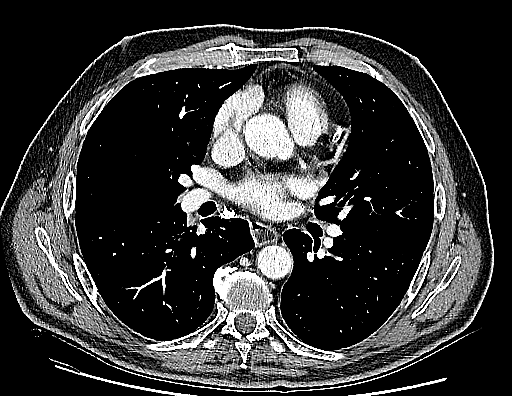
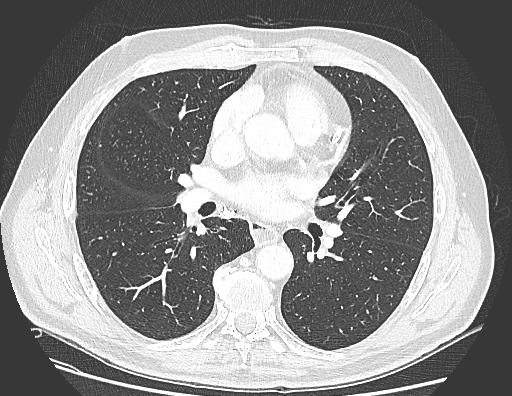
CT of the lungs with intravenous contrast, axial image through the mid lungs, shown in a soft-tissue window and a lung window.
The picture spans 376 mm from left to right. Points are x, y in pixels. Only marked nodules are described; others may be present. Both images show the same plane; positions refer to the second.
Findings: Lung nodule in the right mid zone, anterior, about 3 mm. It lies at (100, 145).
IMPRESSION: Right mid lung: lung nodule, 3 mm.